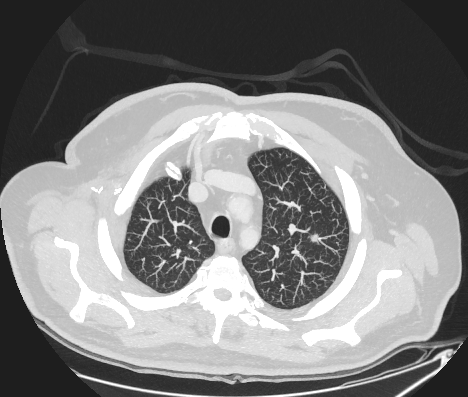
Chest CT, contrast-enhanced, axial maximum intensity projection, 10 mm slab, lung window settings.
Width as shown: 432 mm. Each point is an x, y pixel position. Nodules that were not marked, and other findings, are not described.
A solid lung nodule is seen in the left upper lobe; it measures about 0.9 x 0.7 cm on this projection. Position: (315, 239).